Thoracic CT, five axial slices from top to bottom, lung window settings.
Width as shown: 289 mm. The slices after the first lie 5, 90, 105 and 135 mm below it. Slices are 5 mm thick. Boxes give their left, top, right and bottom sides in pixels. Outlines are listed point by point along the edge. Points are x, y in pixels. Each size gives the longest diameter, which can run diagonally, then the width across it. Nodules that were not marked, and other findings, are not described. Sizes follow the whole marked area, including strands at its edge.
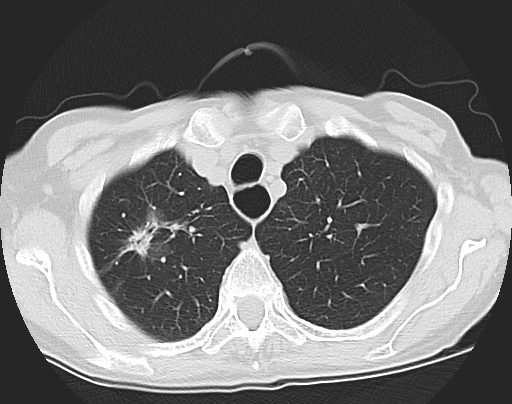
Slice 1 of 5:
Mass in the right upper lung, about 34 x 17 mm. Its edge follows (156, 211) (149, 210) (146, 214) (145, 226) (143, 228) (136, 227) (131, 231) (127, 241) (120, 248) (118, 257) (134, 251) (145, 261) (154, 233) (162, 228) (159, 225).
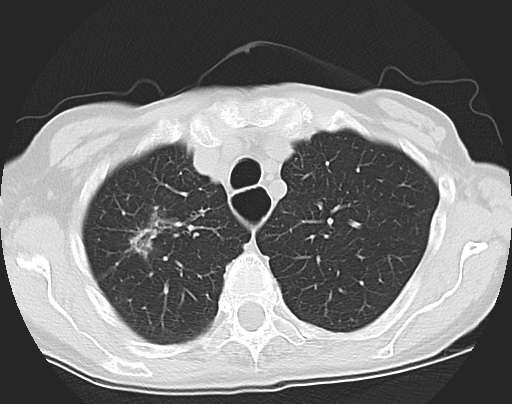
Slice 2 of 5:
There is a mass in the right upper lung, measuring about 35 x 20 mm. Its outline runs through (177, 218) (167, 218) (166, 212) (153, 213) (143, 228) (142, 221) (139, 232) (129, 237) (125, 251) (147, 259) (152, 242) (165, 229) (171, 229).
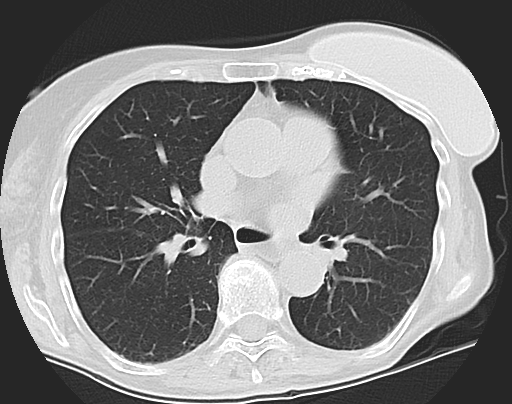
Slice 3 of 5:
No nodule is marked on this slice.
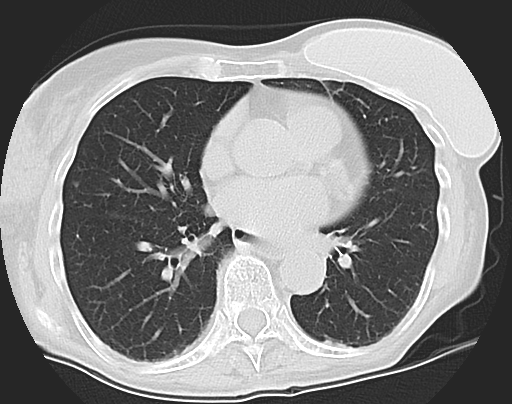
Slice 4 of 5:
A nodule is seen in the right lung; it measures about 4 mm on this slice. Location on the image: left=73, top=181, right=79, bottom=187.
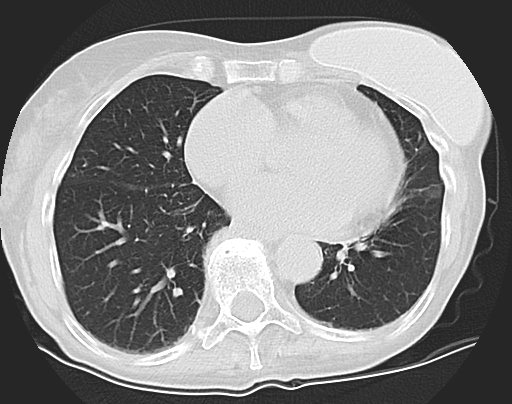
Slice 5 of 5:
No nodule is marked on this slice.
Impression: These slices show two lesions in the right lung.